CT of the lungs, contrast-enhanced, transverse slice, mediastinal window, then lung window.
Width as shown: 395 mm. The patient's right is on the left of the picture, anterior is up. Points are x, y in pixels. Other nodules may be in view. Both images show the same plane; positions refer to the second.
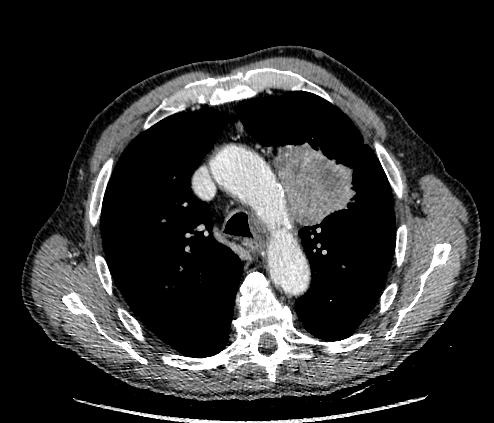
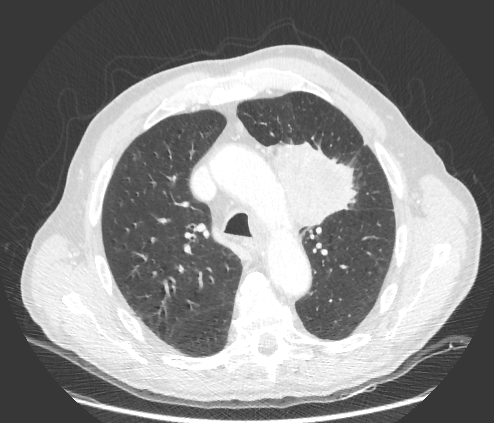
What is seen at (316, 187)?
Solid mass in the left upper lobe, abutting the mediastinal or hilar structures, about 82 x 60 mm. It is dense throughout, with no ground-glass part. It is of soft-tissue attenuation, about 60 HU.